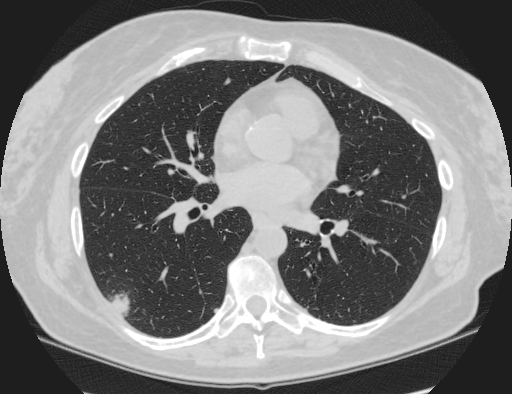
Chest CT without contrast, an overview slice, then enlarged views.
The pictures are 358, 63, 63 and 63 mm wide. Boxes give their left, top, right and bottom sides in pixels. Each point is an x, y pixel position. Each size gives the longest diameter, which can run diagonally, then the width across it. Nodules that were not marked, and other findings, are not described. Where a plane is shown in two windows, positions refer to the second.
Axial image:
There are two pulmonary nodules on this slice. (1) 19 by 13 mm solid nodule in the right lung, posterior, within left=109, top=294, right=130, bottom=318. (2) Nodule, 5 by 3 mm, in the right lung, posteriorly, at (216, 310).
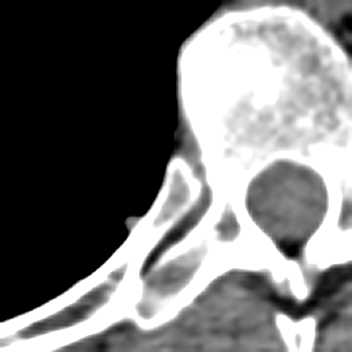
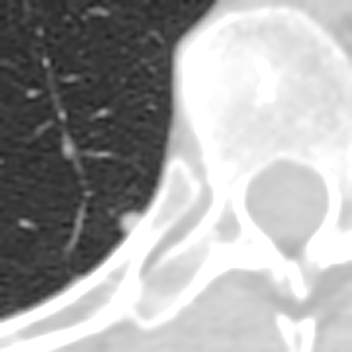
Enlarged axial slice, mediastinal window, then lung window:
A nodule is seen in the right lung; it measures about 5 by 3 mm on this slice. It lies within left=121, top=211, right=142, bottom=233.
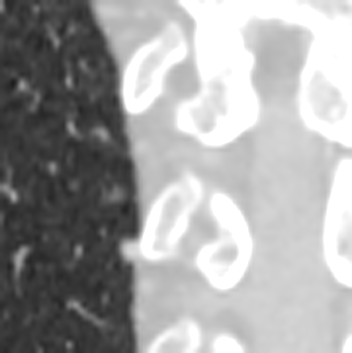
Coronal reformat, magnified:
Nodule in the right lung, about 4 mm. Location on the image: left=121, top=241, right=139, bottom=257.
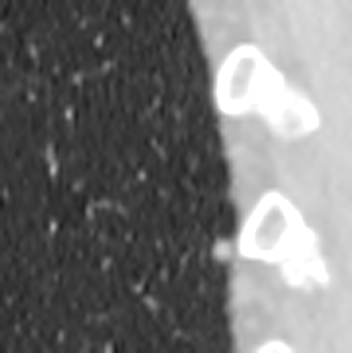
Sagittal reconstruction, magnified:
This plane shows a nodule of about 4 mm in the right lung. It lies within left=213, top=241, right=233, bottom=257.
Summary: Two nodules are seen on these slices in the right lung.